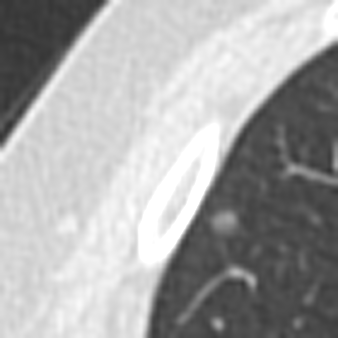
Thoracic CT, enlarged transverse slice, lung window.
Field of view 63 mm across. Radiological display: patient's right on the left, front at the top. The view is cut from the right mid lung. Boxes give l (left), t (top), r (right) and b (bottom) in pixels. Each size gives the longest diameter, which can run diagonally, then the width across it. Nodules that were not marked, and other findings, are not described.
On this image: This slice shows a lung nodule of about 0.6 x 0.5 cm in the mid zone of the right lung, subpleural. It lies within l=212, t=212, r=240, b=240.
Conclusion: Lung nodule in the mid zone of the right lung, 0.6 cm.